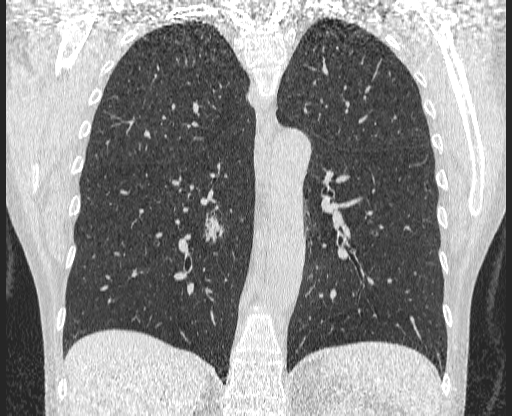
CT of the chest, coronal reconstruction, lung window settings.
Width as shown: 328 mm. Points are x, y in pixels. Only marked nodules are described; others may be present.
{"findings": "A nodule is seen in the right lung; it measures about 16 x 12 mm on this plane.", "position": "It lies at (212, 228)."}